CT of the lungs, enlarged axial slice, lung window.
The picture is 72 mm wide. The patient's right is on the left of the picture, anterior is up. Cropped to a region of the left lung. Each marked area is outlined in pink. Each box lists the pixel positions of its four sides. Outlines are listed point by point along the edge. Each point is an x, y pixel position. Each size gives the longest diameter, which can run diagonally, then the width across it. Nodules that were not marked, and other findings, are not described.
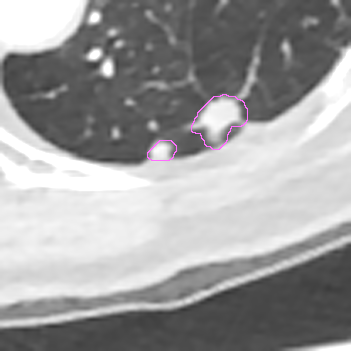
{"findings": "This slice shows two pulmonary nodules. (1) 0.6 x 0.4 cm lung nodule in the left lung, in contact with the chest wall pleura, within left=149, top=142, right=174, bottom=158. (2) Solid lung nodule, 1.2 x 1.0 cm, in the left lung, outline (234, 98) (214, 98) (199, 113) (193, 130) (200, 131) (207, 144) (218, 147) (229, 126) (244, 121) (245, 109)."}